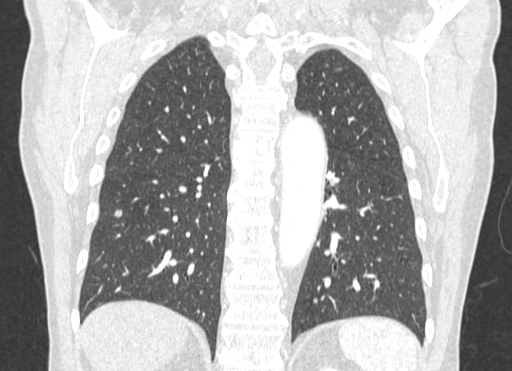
CT of the lungs with intravenous contrast, coronal reconstruction, lung window.
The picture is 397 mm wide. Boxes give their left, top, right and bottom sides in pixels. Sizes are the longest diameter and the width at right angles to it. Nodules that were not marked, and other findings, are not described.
Solid nodule in the right lung, about 6 mm. It is dense throughout, with no ground-glass part. Location on the image: left=115, top=210, right=122, bottom=217.